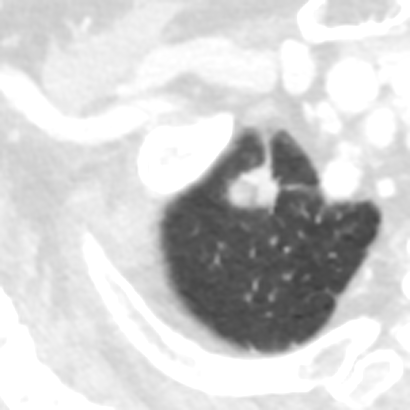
Chest CT, series of five magnified axial images, cranial to caudal, lung window.
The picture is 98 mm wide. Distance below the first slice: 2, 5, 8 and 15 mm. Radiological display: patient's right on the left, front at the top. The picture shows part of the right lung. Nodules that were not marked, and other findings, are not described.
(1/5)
There is a solid lung nodule in the right lung, measuring about 13 by 10 mm. It is larger on the slices below.
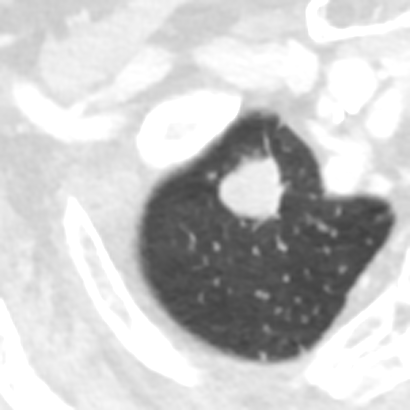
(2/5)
Solid lung nodule in the right lung, about 16 by 15 mm.
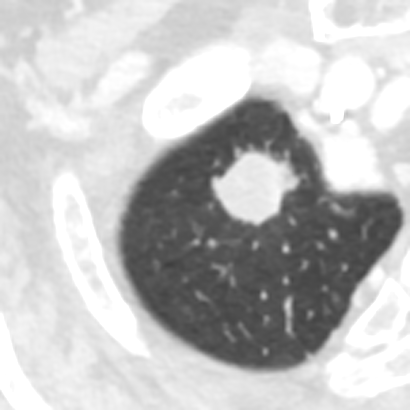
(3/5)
A solid lung nodule is seen in the right lung; it measures about 20 by 18 mm on this slice. It is of uniform soft-tissue density and hides the vessels within it.
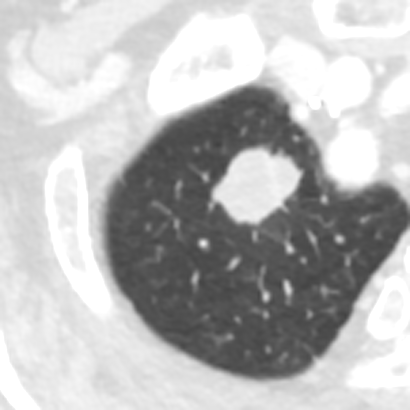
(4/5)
There is a solid lung nodule in the right lung, measuring about 21 by 17 mm.
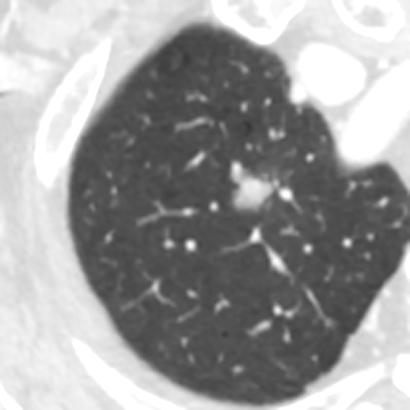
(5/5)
There is a solid lung nodule in the right lung, measuring about 10 by 9 mm. This slice passes near its lower edge.
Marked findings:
Solid lung nodule in the right lung. It is 21 by 17 mm at its widest and spans 19 mm craniocaudally.